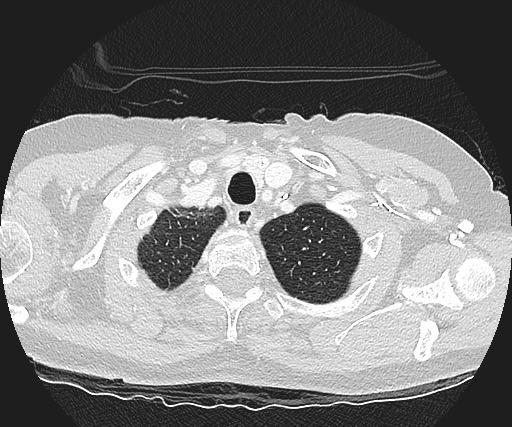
CT of the lungs, contrast-enhanced, series of seven axial images, cranial to caudal, lung window settings.
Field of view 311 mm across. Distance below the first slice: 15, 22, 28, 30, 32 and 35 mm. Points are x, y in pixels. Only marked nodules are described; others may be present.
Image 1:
No nodule is marked on this slice.
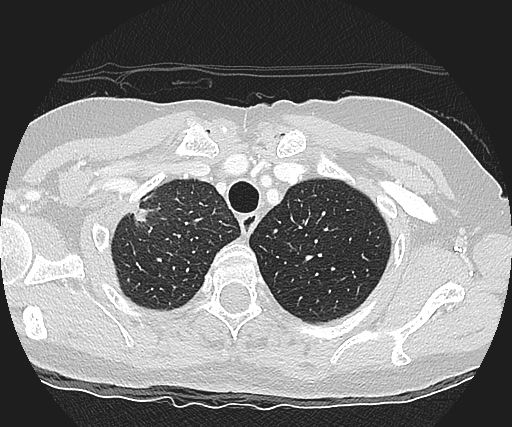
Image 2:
This slice shows a solid nodule of about 9 by 7 mm in the right upper zone. This slice passes near its upper edge. Location on the image: (141, 216).
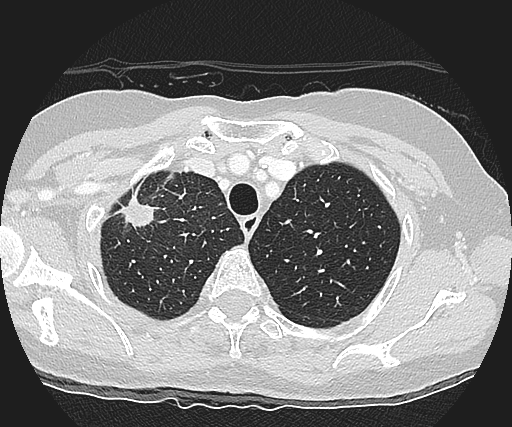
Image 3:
At this level it is about 20 by 18 mm. It is of uniform soft-tissue density and hides the vessels within it. Location on the image: (138, 215).
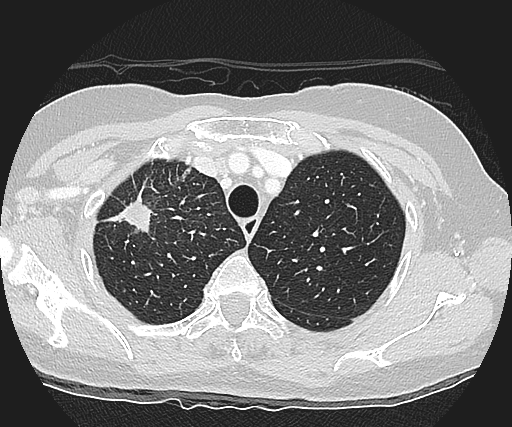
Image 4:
It measures about 21 by 17 mm on this slice. It lies at (138, 215).
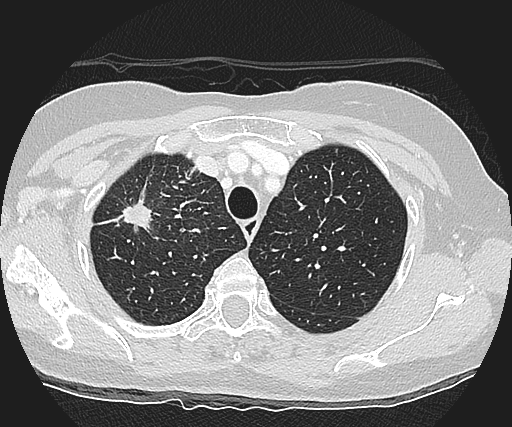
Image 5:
At this level it is about 19 by 15 mm. It lies at (138, 216).
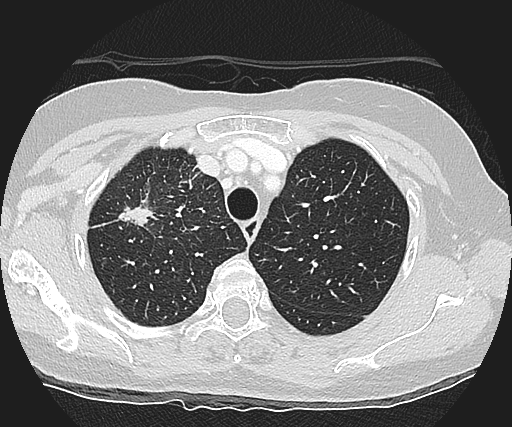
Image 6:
It measures about 17 by 12 mm on this slice. Location on the image: (140, 215).
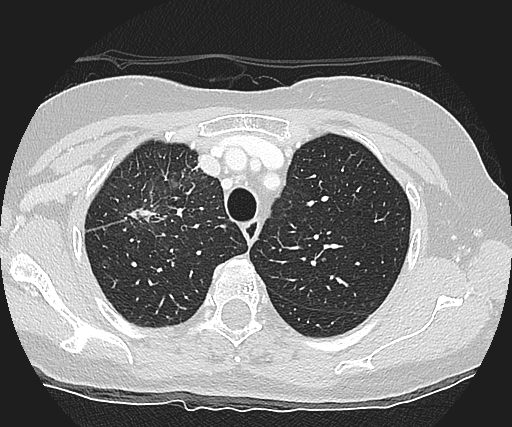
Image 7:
The nodule measures about 6 mm here. It is larger on the slices above. Location on the image: (133, 215).
IMPRESSION: Solid nodule in the right upper zone. It has a volume of about 3.5 mL and a craniocaudal extent of 21 mm.